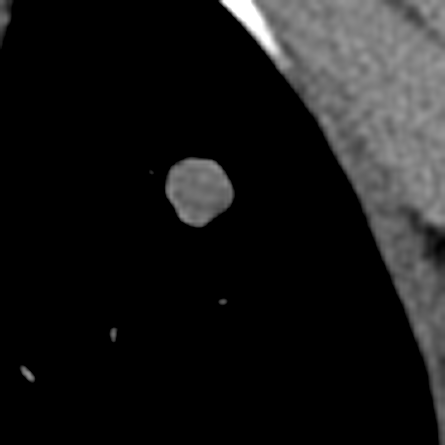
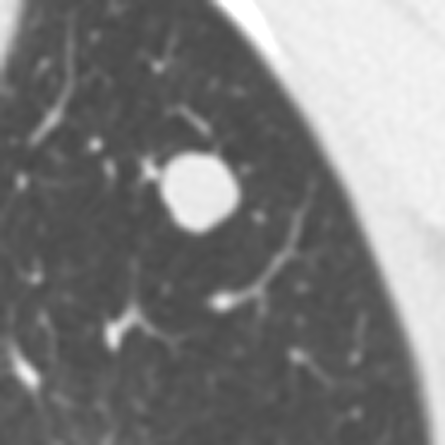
CT of the chest, one nodule in several planes.
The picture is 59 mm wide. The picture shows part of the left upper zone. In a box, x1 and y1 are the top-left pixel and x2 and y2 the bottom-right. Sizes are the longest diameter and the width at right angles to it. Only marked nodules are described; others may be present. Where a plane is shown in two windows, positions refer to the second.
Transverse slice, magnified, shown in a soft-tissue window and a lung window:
There is a solid nodule in the left upper lung, measuring about 13 by 12 mm. Position: x1=158 y1=144 x2=248 y2=238.
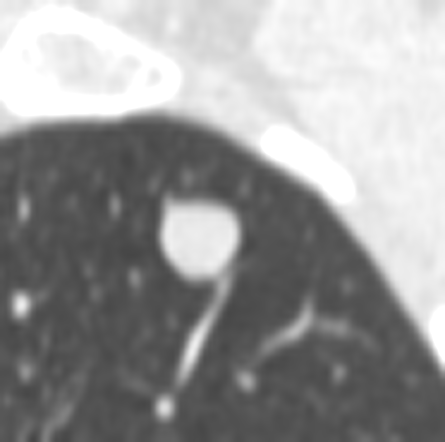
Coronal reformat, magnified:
There is a solid nodule in the left upper zone, measuring about 13 by 12 mm. It lies within x1=158 y1=202 x2=244 y2=284.
Impression: Solid nodule in the upper zone of the left lung. It measures 13 by 12 mm on its widest slice and 11 mm from top to bottom, volume about 810 mm³.